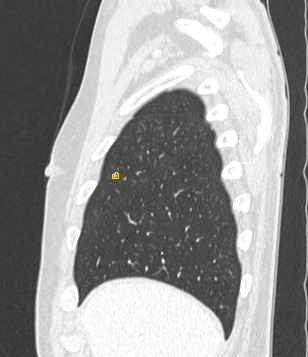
CT of the chest, contrast-enhanced, sagittal reformat, lung window settings.
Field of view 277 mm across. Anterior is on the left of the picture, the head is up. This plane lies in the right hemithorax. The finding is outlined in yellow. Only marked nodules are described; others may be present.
- Findings: This plane shows a nodule of about 5 mm in the right mid zone, anteriorly.